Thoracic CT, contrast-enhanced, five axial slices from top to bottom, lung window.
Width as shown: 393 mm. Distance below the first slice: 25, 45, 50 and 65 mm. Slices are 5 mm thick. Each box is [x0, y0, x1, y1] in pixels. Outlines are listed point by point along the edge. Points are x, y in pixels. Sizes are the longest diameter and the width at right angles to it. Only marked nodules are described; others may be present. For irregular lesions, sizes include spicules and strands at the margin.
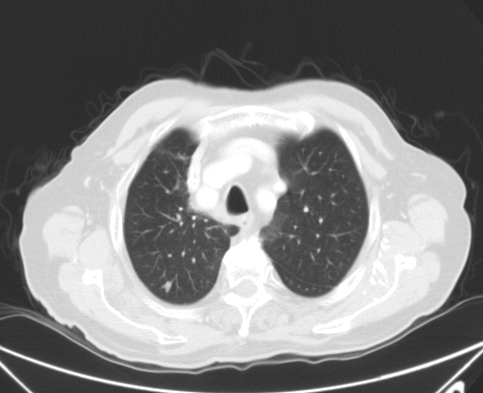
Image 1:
Ovoid nodule in the right upper zone, posteriorly, close to the pleura, about 8 by 6 mm. It lies about 8 mm from the chest wall pleura. It lies within [163, 282, 170, 292].
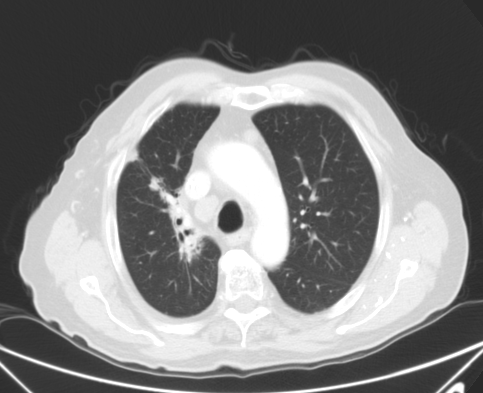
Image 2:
This slice shows a nodule of about 15 by 14 mm in the right upper lobe. It lies within [148, 175, 163, 192].
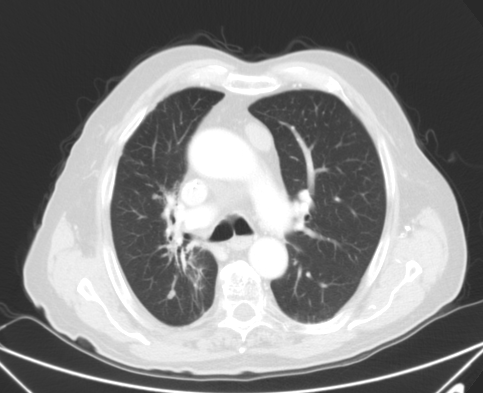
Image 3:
This slice shows an oval nodule of about 9 by 6 mm in the right lung, posteriorly, surrounded by aerated lung. Location on the image: [168, 290, 175, 299].
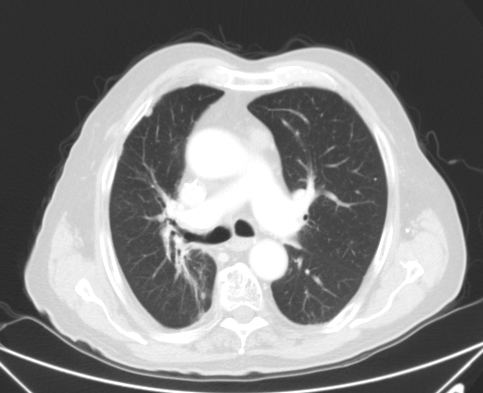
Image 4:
There are three pulmonary nodules on this slice. (1) 6 by 4 mm nodule in the right lung, anterior, in contact with the chest wall pleura, at (148, 114). (2) Nodule, 5 mm, in the right lung, at (159, 217). (3) 8 by 6 mm nodule in the right lung, posterior, at (203, 294).
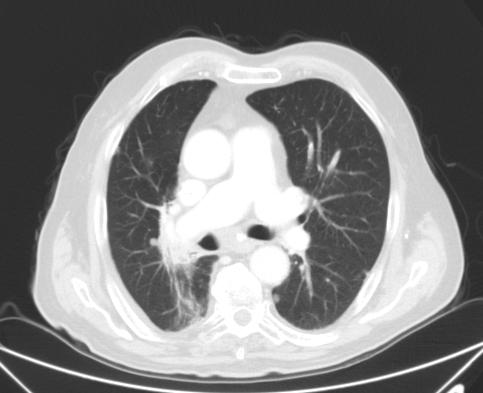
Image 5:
At least two lesions are seen on this slice. (1) 49 by 39 mm group of merging nodules or irregular mass in the right lower lobe, posterior, outline 163,215 160,233 157,238 152,238 151,243 160,250 170,274 172,264 189,263 197,258 200,252 196,248 179,244 172,234 171,217. (2) Nodule, 7 by 5 mm, in the left mid zone, posterior, against the mediastinum or hilum, within [274, 296, 280, 303].
Summary: These slices show multiple lesions in both lungs.